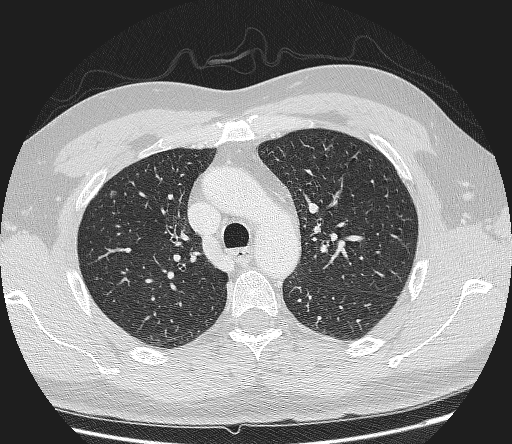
Chest CT, five axial slices from top to bottom, lung window settings.
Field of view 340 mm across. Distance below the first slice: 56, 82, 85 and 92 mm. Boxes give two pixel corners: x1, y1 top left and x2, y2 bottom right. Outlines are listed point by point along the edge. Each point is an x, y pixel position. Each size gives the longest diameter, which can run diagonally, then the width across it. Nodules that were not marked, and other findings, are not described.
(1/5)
A solid nodule is seen in the right upper lobe, anteriorly; it measures about 6 by 3 mm on this slice. It is larger on the slices below. It lies within x1=111 y1=191 x2=117 y2=198.
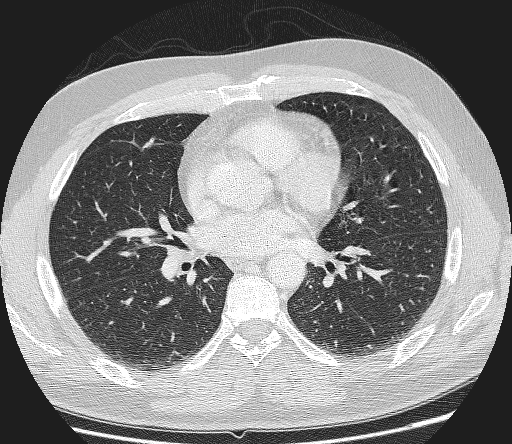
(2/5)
No nodule is recorded at this level.
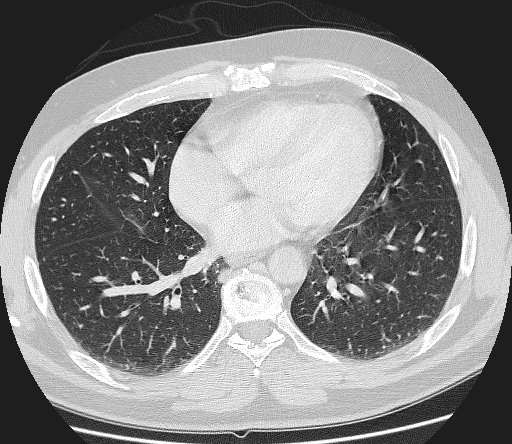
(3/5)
A solid nodule is seen in the right lower lobe; it measures about 10 by 6 mm on this slice. It is larger on the slices below. Its bounding box is x1=218 y1=269 x2=228 y2=282.
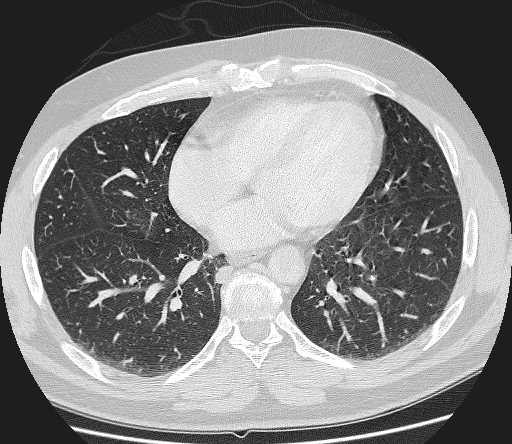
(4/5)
This slice shows an ovoid solid nodule of about 14 by 9 mm in the right lower lobe. It is of uniform soft-tissue density and hides the vessels within it. Outline: 232,267 226,266 219,270 216,276 216,280 220,283 224,282 231,273.
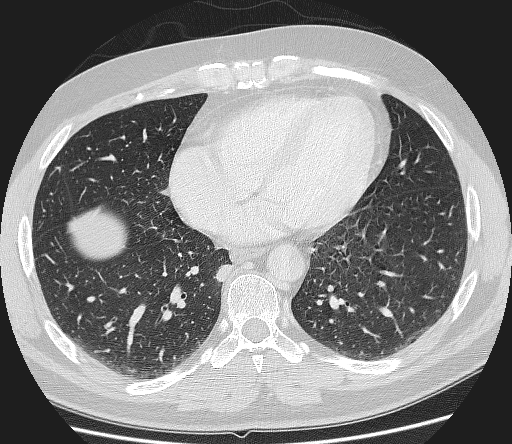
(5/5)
There is an ovoid solid nodule in the right lower lobe, measuring about 13 by 9 mm. Its edge follows 230,266 220,267 216,273 216,279 223,282 231,269.
Impression: These slices show two nodules in the right lung.